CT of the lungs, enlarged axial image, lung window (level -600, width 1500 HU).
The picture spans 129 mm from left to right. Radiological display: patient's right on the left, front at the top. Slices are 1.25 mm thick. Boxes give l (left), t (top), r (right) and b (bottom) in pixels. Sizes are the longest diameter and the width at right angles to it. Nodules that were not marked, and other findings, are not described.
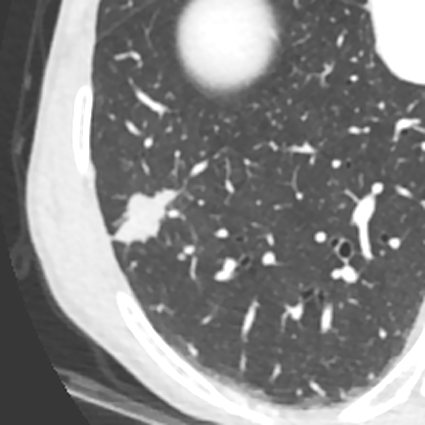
FINDINGS: A solid nodule is seen in the lung; it measures about 21 x 14 mm on this slice. Location on the image: l=113, t=192, r=167, b=240.